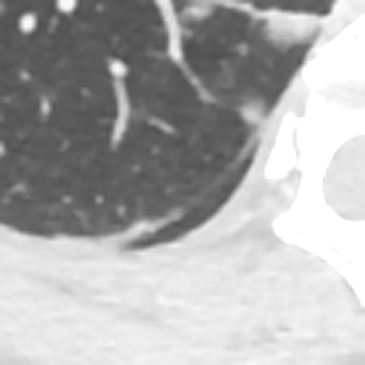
CT of the lungs, three magnified axial slices from top to bottom, lung window.
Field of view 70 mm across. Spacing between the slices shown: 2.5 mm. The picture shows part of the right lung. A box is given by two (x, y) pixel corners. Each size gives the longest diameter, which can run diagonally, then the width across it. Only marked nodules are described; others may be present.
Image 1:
This slice shows three pulmonary nodules. (1) 0.5 x 0.3 cm pulmonary nodule in the right lung, within (188, 7)-(215, 21). (2) Solid pulmonary nodule, 0.5 x 0.4 cm, in the right lung, within (243, 100)-(264, 124). (3) Solid pulmonary nodule, 1.1 x 0.8 cm, in the right lung, within (269, 11)-(323, 51).
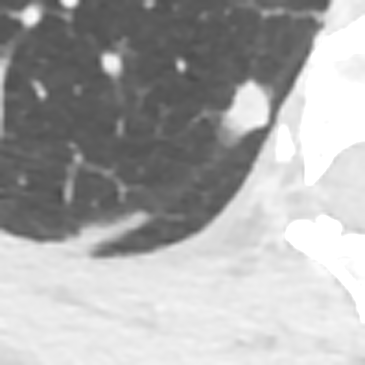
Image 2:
This slice shows a solid pulmonary nodule of about 1.4 x 1.0 cm in the right lung. It lies within (221, 81)-(276, 146).
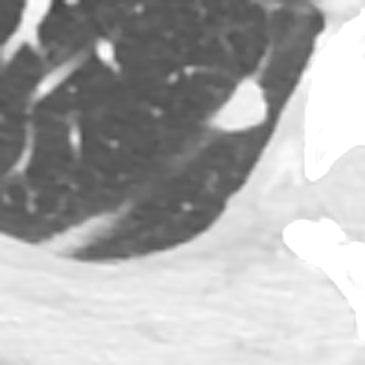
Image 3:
This slice shows a solid pulmonary nodule of about 1.2 x 1.0 cm in the right lung. It is of uniform soft-tissue density and hides the vessels within it. Position: (214, 78)-(272, 135).
IMPRESSION: These slices show multiple nodules in the right lung.